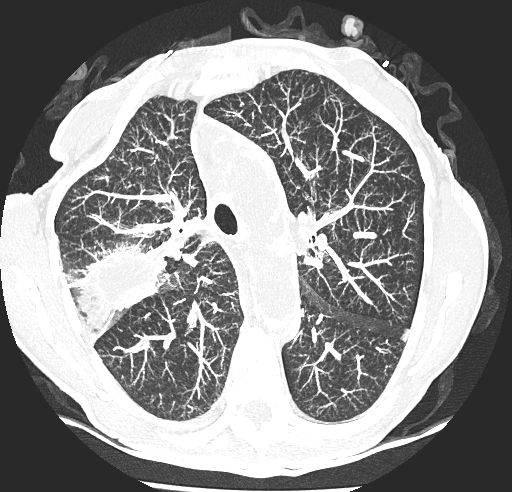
Chest CT, 11 mm axial MIP, lung window.
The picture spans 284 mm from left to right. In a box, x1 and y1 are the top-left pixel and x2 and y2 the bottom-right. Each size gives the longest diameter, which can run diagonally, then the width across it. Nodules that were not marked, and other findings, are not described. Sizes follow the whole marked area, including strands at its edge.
{"findings": "This projection shows a group of merging nodules or irregular mass of about 68 by 48 mm in the right lung.", "position": "It lies within x1=63 y1=244 x2=168 y2=343."}